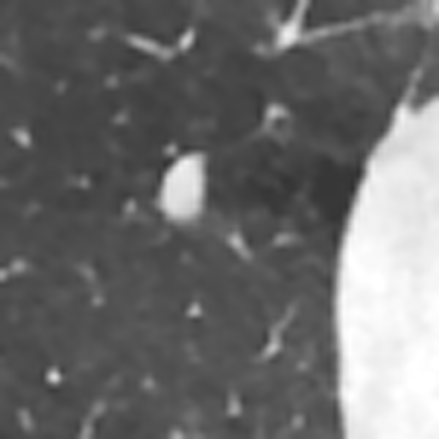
Chest CT, enlarged transverse slice, lung window.
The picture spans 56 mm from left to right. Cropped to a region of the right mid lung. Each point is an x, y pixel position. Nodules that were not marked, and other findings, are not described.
FINDINGS: This slice shows a solid pulmonary nodule of about 0.9 x 0.6 cm in the right mid zone. This slice passes near its upper edge. Position: (186, 197).